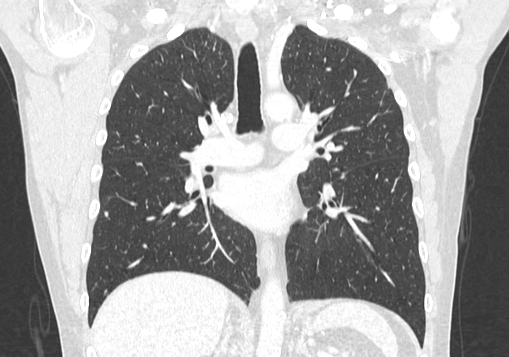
CT of the chest, coronal reformat, lung window (level -600, width 1500 HU).
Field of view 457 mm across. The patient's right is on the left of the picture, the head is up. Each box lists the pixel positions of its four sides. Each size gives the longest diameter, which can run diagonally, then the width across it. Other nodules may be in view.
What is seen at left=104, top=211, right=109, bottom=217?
Nodule in the right lung, about 6 mm.